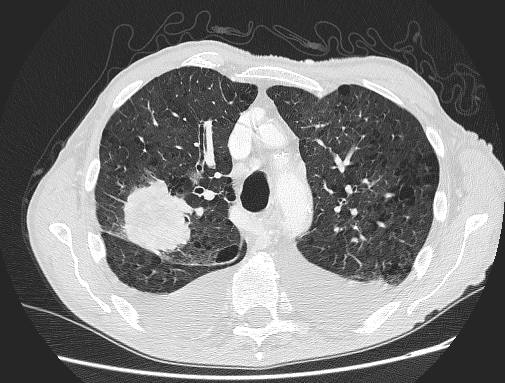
CT of the lungs, contrast-enhanced, axial image, lung window (level -500, width 1500 HU).
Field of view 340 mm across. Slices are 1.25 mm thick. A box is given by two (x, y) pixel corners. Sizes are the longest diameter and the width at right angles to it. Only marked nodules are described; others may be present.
Solid mass in the right upper lung, about 53 by 47 mm. It is of uniform soft-tissue density and hides the vessels within it. Its bounding box is (124, 179)-(193, 257).